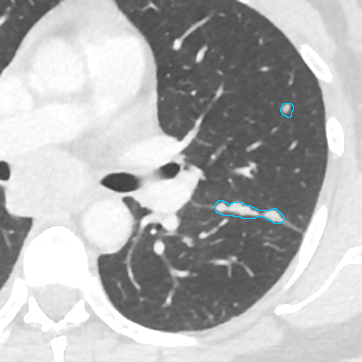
Chest CT, enlarged axial slice, lung window.
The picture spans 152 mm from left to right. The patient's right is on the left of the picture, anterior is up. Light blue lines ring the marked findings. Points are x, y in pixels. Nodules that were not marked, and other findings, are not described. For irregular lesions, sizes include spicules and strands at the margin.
At least two nodules are seen on this slice. (1) 2.8 x 0.6 cm elongated opacity, at (237, 209). (2) Nodule, 0.5 x 0.4 cm, at (286, 109).